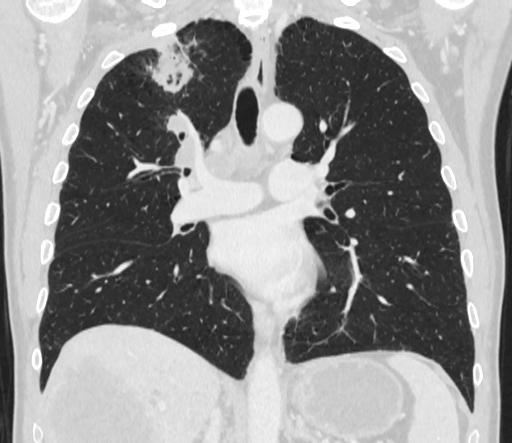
Chest CT with intravenous contrast, coronal reconstruction, lung window.
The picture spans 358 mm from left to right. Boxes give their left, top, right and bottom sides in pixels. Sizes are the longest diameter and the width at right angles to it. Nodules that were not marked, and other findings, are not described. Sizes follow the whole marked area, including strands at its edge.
{"findings": "Two lesions are seen on this plane. (1) 40 by 27 mm mass in the right apical zone, within left=153, top=36, right=191, bottom=92. (2) Solid pulmonary nodule, 16 by 16 mm, in the right upper zone, within left=168, top=114, right=188, bottom=131.", "impression": "Multiple pulmonary lesions in the right lung, up to 40 mm here."}